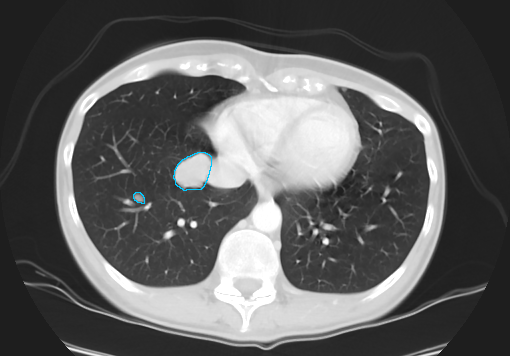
CT of the chest, axial image at the level of the lower lung zones, lung window (level -450, width 1500 HU).
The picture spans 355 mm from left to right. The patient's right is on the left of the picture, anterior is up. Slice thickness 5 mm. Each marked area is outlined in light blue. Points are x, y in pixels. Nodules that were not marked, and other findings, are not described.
Description: This slice shows two pulmonary lesions. (1) 8 by 5 mm nodule in the right lower zone, surrounded by aerated lung, at (137, 196). (2) Solid mass, 30 by 23 mm, in the right lower lung, at (191, 173).
Summary: Multiple pulmonary lesions in the right lung, up to 30 mm here.